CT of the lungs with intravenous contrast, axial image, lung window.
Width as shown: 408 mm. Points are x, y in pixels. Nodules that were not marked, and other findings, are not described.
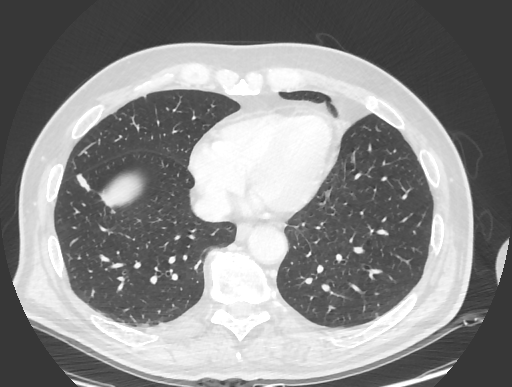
FINDINGS: This slice shows a solid nodule of about 0.4 x 0.3 cm in the right lung. This slice passes near its lower edge. Position: (112, 212).